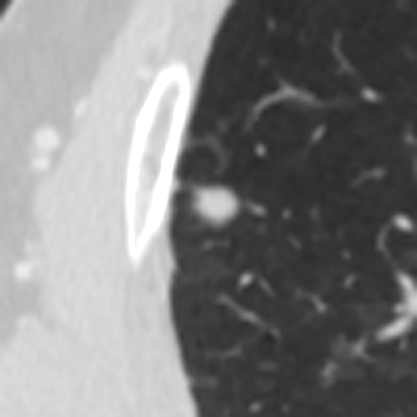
Thoracic CT, series of four magnified axial images, cranial to caudal, lung window.
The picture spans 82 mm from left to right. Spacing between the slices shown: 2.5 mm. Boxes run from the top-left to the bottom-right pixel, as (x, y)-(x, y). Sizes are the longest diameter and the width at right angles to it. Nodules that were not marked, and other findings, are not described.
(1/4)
There is a solid nodule in the lung, measuring about 0.8 x 0.6 cm. Position: (200, 196)-(237, 220).
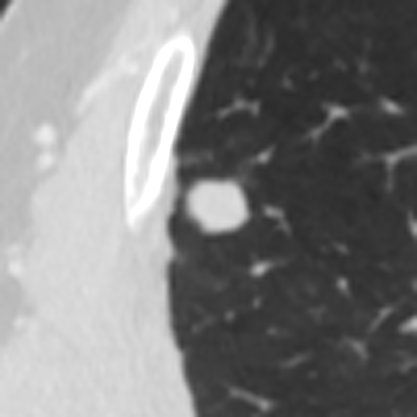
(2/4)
A solid nodule is seen in the lung; it measures about 1.0 x 0.9 cm on this slice. Position: (192, 183)-(241, 228).
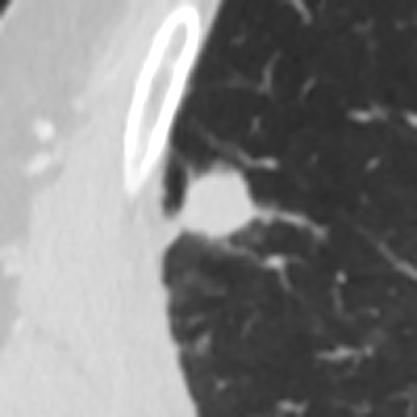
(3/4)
Solid nodule in the lung, about 1.4 x 1.1 cm. Position: (179, 179)-(249, 233).
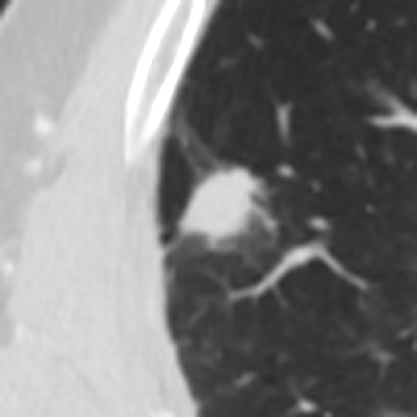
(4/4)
This slice shows a solid nodule of about 1.5 x 1.2 cm in the lung. It is dense throughout, with no ground-glass part. Its bounding box is (184, 175)-(253, 237).
Impression: Solid nodule in the lung, up to 1.5 cm on these images.